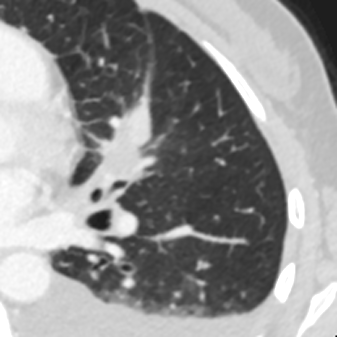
CT of the chest, targeted transverse slice, lung window.
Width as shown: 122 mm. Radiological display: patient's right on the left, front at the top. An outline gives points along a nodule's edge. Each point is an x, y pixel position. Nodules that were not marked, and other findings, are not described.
On this image: This slice shows a solid mass of about 31 by 13 mm in the lung. Its edge follows (143, 91) (134, 107) (120, 123) (107, 153) (109, 169) (113, 171) (125, 171) (140, 159) (138, 147) (144, 145) (153, 133) (148, 94).